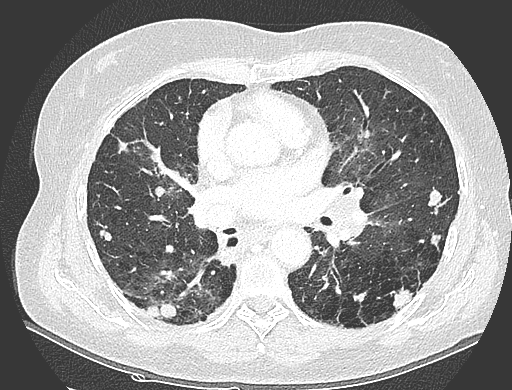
Chest CT, contrast-enhanced, axial image, lung window.
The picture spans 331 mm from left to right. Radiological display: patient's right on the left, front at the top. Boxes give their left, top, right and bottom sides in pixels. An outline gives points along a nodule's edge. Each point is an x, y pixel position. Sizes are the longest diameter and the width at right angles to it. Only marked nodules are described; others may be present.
On this image: There are nine pulmonary nodules on this slice. (1) 7 by 5 mm nodule in the right lung, within left=104, top=232, right=112, bottom=241. (2) 8 by 6 mm solid nodule in the right lung, anterior, within left=119, top=141, right=126, bottom=151. (3) 7 mm nodule in the right lung, within left=156, top=187, right=165, bottom=197. (4) 20 by 11 mm nodule in the right lung, posteriorly, outline (147, 309) (147, 312) (149, 314) (156, 317) (161, 315) (166, 318) (174, 318) (177, 316) (177, 309) (169, 303) (163, 303) (159, 309) (154, 305) (150, 306). (5) 9 by 6 mm nodule in the left mid zone, posterior, within left=354, top=292, right=366, bottom=302. (6) Nodule, 6 by 4 mm, in the left mid zone, anteriorly, at (367, 136). (7) 15 by 11 mm nodule in the left mid lung, posteriorly, abutting the pleura, outline (407, 289) (397, 293) (394, 296) (393, 304) (395, 308) (402, 306) (412, 299) (412, 294). (8) Nodule, 13 by 9 mm, in the mid zone of the left lung, peripheral, outline (440, 191) (434, 189) (431, 192) (428, 206) (432, 206) (441, 200) (442, 195). (9) 9 by 5 mm nodule in the left mid zone, within left=432, top=234, right=440, bottom=246.
Summary: Multiple pulmonary nodules in both lungs, up to 20 mm here.